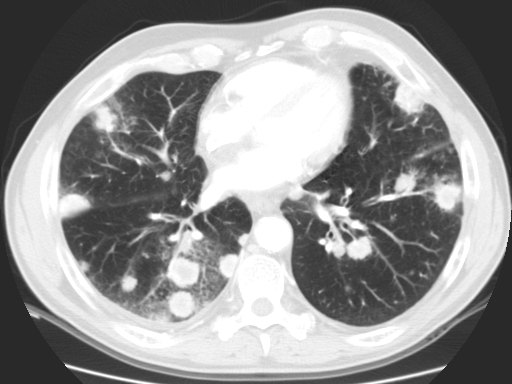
Thoracic CT, contrast-enhanced, axial slice, lung window settings.
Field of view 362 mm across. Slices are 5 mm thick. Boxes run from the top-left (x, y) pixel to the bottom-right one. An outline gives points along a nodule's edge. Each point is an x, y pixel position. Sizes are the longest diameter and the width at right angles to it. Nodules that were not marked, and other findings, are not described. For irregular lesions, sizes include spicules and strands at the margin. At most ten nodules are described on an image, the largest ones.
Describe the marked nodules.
This slice shows many nodules. (1) Nodule, 23 x 16 mm, in the right lung, in contact with the chest wall pleura, outline 89,201 82,195 79,195 78,193 67,194 60,200 59,209 61,217 65,217 68,214 77,211 88,209 90,207. (2) Nodule, 22 x 18 mm, in the right lung, anterior, outline 100,105 95,109 96,115 95,128 96,130 112,133 116,129 118,117 110,110 107,105 104,104. (3) 20 x 19 mm solid nodule in the right lung, posterior, within (169, 290) to (193, 317). (4) Solid nodule, 23 x 22 mm, in the right lung, posteriorly, within (169, 260) to (199, 288). (5) 18 x 12 mm nodule in the lower zone of the right lung, posteriorly, away from the chest wall, outline 190,231 184,234 178,249 178,253 188,255 193,253 194,238 193,234. (6) Nodule, 16 x 12 mm, in the lower zone of the right lung, posteriorly, outline 237,257 225,257 221,260 220,271 223,275 229,276 233,272. (7) 28 x 16 mm cluster of touching nodules or irregular nodule in the lower zone of the left lung, surrounded by aerated lung, outline 371,246 369,240 365,237 353,241 346,251 345,246 339,240 335,240 332,244 333,249 337,255 342,256 347,252 358,259 369,254. (8) 17 x 13 mm nodule in the left lower lung, surrounded by aerated lung, outline 415,175 413,174 402,175 396,182 397,191 399,193 404,193 411,187 414,187 416,184. (9) 25 x 15 mm nodule in the left lower zone, anteriorly, outline 400,84 397,89 397,103 409,113 416,114 420,112 424,104 414,97 403,84. (10) Nodule, 22 x 19 mm, in the left lung, abutting the pleura, outline 443,182 436,189 436,201 446,212 450,212 454,209 461,197 461,194 457,186 458,185.